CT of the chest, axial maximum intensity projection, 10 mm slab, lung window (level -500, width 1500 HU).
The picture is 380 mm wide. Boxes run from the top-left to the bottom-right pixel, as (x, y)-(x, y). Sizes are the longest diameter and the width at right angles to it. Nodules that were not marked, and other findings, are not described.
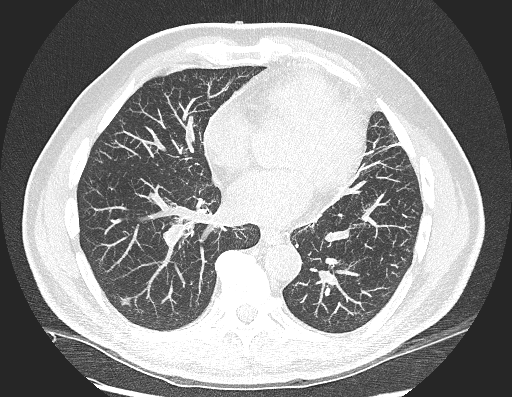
This projection shows a nodule of about 9 x 7 mm in the right lung, posterior. Position: (122, 296)-(132, 306).